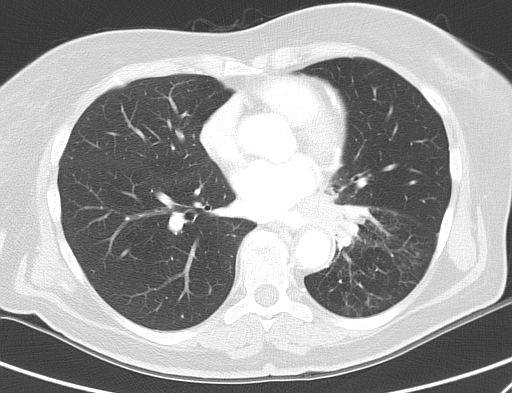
CT of the chest, axial image, lung window.
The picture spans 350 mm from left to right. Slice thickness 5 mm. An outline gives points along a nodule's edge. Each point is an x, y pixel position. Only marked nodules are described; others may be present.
- Findings: A solid mass is seen in the left lung; it measures about 47 by 34 mm on this slice.
- Position: Its edge follows (296, 205) (310, 223) (338, 240) (351, 236) (350, 223) (358, 221) (363, 215) (362, 207) (337, 205) (333, 199) (338, 195) (331, 190) (318, 191).
- Impression: Left lung: solid mass, 47 mm.